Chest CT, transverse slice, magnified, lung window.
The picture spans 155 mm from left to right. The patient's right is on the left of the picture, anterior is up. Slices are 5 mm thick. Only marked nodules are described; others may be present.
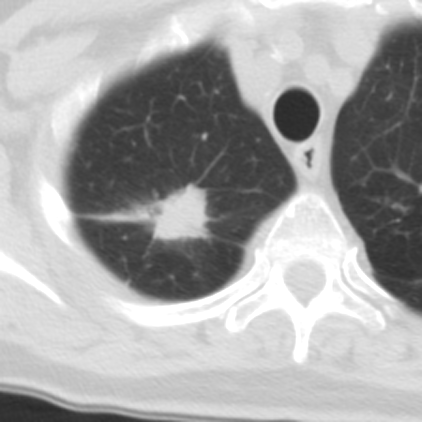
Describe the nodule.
A solid mass is seen in the lung; it measures about 26 by 22 mm on this slice.